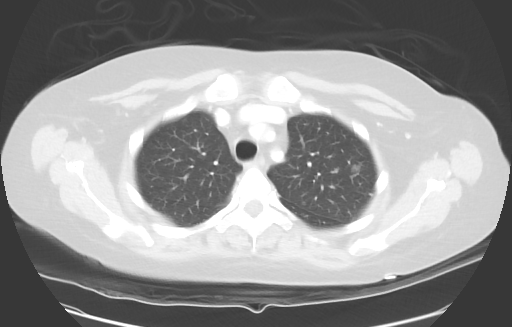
Chest CT with intravenous contrast, axial slice, lung window settings.
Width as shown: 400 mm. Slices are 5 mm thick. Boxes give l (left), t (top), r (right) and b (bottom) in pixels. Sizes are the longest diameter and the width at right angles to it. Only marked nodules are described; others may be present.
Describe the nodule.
This slice shows a nodule of about 1.2 x 0.9 cm in the left upper lung, peripheral.
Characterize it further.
It lies about 9 mm from the chest wall pleura.
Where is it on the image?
Position: l=350, t=162, r=362, b=173.